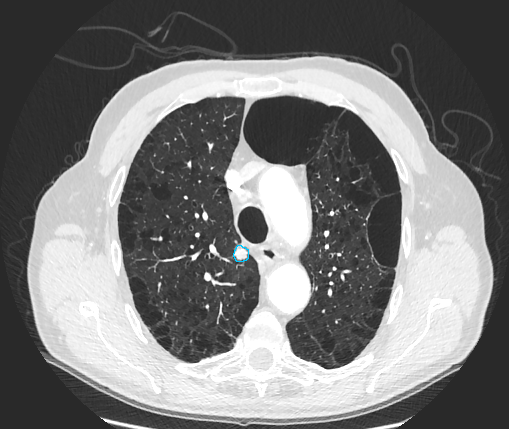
CT of the chest, transverse slice, lung window (level -550, width 1400 HU).
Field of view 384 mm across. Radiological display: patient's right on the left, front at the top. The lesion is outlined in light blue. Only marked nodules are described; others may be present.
There is a solid nodule in the upper zone of the right lung, against the mediastinum or hilum, measuring about 1.2 x 1.1 cm. It is of uniform soft-tissue density and hides the vessels within it.